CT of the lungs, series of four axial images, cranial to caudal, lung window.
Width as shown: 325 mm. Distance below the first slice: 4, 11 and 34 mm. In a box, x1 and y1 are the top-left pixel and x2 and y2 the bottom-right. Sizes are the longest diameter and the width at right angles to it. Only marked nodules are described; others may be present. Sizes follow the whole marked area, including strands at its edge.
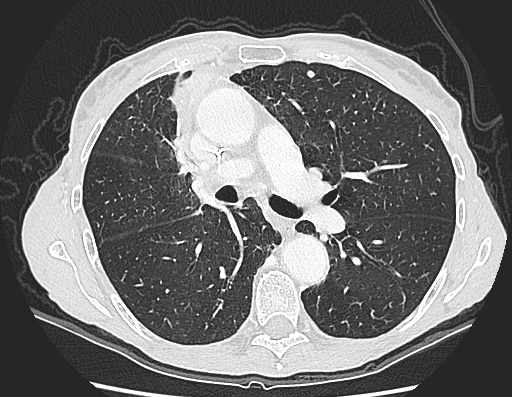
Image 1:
This slice shows a solid mass of about 56 x 23 mm in the right lung, anterior. Its bounding box is x1=171 y1=70 x2=213 y2=156.
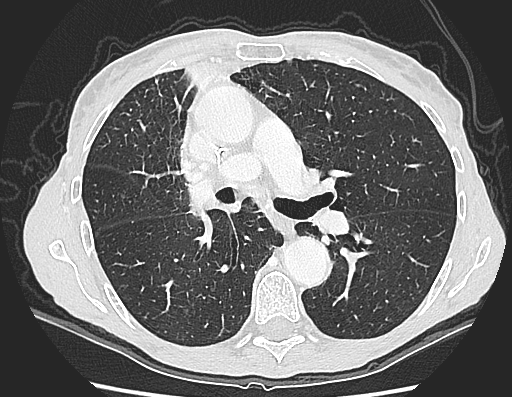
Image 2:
At this level it is about 31 x 20 mm. It is larger on the slices above. Its bounding box is x1=185 y1=63 x2=217 y2=107.
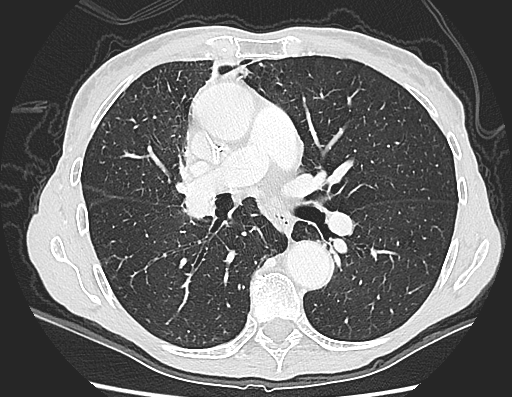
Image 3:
It measures about 23 x 9 mm on this slice. It is larger on the slices above. Position: x1=211 y1=59 x2=244 y2=76.
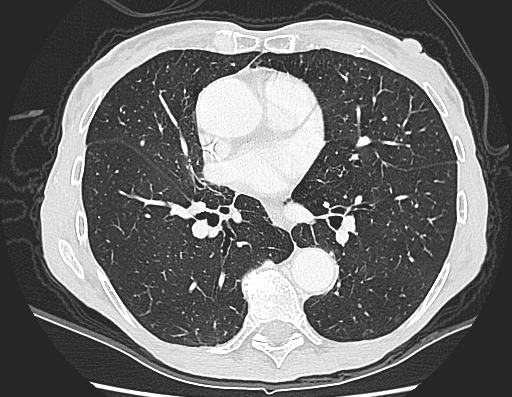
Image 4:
No nodule is marked on this slice.
Conclusion: Mass in the right lung, up to 56 mm on these images.